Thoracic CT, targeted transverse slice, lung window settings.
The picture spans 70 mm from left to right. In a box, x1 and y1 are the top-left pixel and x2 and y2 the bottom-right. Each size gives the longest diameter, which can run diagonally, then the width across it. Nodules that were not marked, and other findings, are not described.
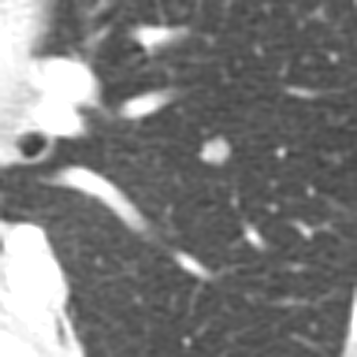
A nodule is seen in the lung, surrounded by aerated lung; it measures about 7 x 5 mm on this slice. Position: x1=205 y1=135 x2=230 y2=169.